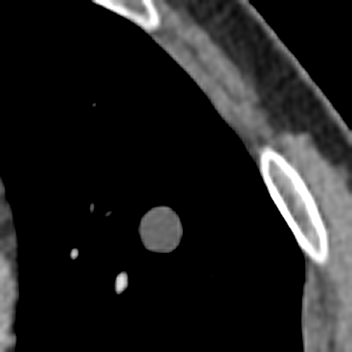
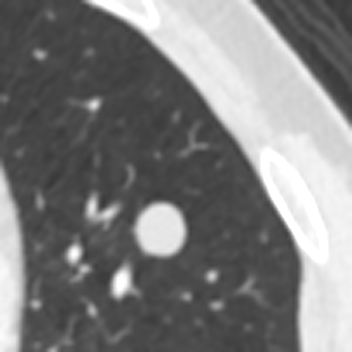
CT of the chest, magnified transverse slice, shown in a soft-tissue window and a lung window.
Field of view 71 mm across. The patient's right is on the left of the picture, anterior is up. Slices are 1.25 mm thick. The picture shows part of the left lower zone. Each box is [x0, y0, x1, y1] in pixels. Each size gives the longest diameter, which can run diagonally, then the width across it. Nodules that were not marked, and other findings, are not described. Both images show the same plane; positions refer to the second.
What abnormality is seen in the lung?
A solid nodule is seen in the left lower lung, surrounded by aerated lung; it measures about 10 by 9 mm on this slice.
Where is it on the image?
Position: [139, 206, 184, 253].